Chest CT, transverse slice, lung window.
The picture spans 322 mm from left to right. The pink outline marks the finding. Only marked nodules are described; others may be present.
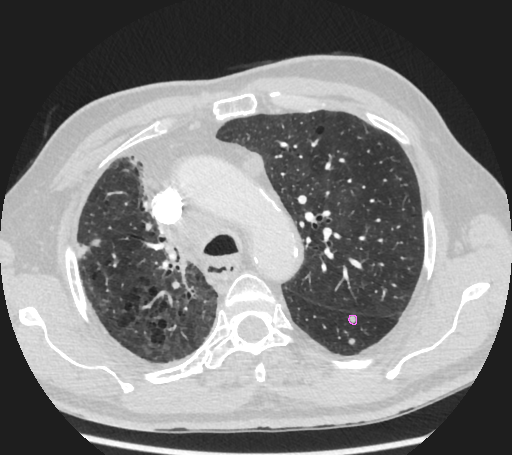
This slice shows a nodule of about 5 mm in the left lung, posteriorly, surrounded by aerated lung.